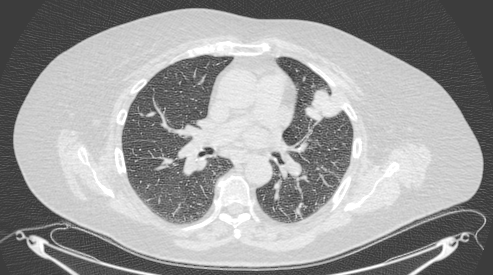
CT of the lungs, axial slice, lung window settings.
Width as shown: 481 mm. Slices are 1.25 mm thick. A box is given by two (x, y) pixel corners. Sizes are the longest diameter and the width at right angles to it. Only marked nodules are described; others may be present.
On this image: This slice shows a solid mass of about 42 x 31 mm in the left lung, anterior, abutting the pleura. Location on the image: (305, 87)-(346, 120).